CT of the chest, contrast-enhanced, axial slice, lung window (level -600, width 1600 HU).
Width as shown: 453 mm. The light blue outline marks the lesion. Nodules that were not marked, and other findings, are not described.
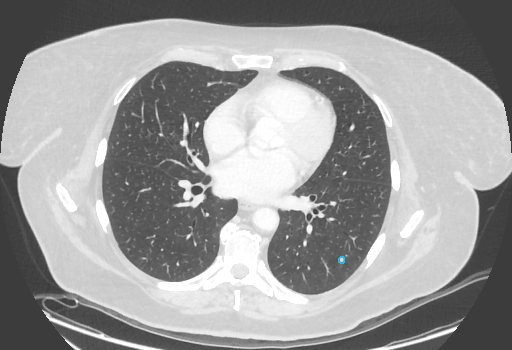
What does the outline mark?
Nodule in the left lung, posterior, about 5 mm.